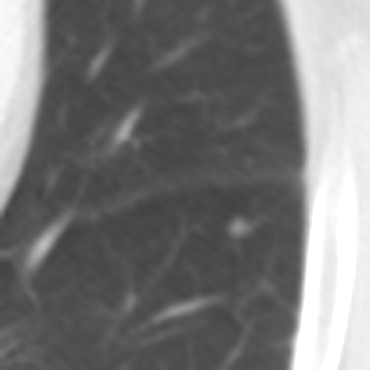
CT of the lungs, transverse slice, magnified, lung window.
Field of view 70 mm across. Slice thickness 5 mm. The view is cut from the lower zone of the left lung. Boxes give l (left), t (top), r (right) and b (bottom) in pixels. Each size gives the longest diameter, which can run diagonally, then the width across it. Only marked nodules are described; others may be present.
A lung nodule is seen in the lower zone of the left lung; it measures about 4 mm on this slice. Position: l=232, t=221, r=247, b=239.